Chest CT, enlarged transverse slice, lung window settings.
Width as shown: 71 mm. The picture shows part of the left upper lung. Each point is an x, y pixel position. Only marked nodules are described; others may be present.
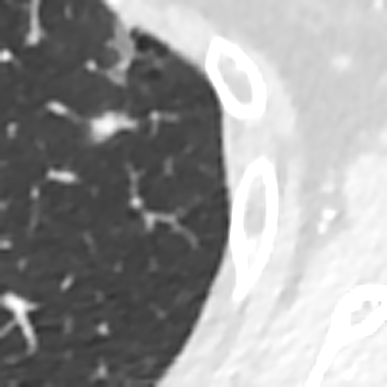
FINDINGS: This slice shows a nodule of about 0.9 x 0.6 cm in the left upper lung. Position: (103, 129).
Impression: Nodule in the left upper zone, mean diameter 0.8 cm.